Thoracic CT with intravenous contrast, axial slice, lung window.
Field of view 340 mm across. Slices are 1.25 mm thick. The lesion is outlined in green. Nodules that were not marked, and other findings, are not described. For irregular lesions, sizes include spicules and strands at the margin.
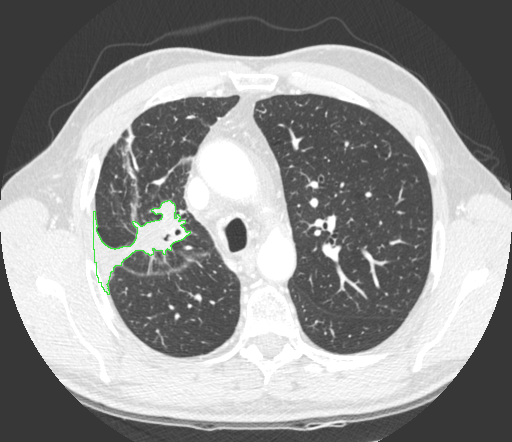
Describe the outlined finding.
A solid mass is seen in the right upper lung, abutting the pleura; it measures about 74 by 60 mm on this slice.
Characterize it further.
A small air space lies inside it, an air bronchogram or a cavity.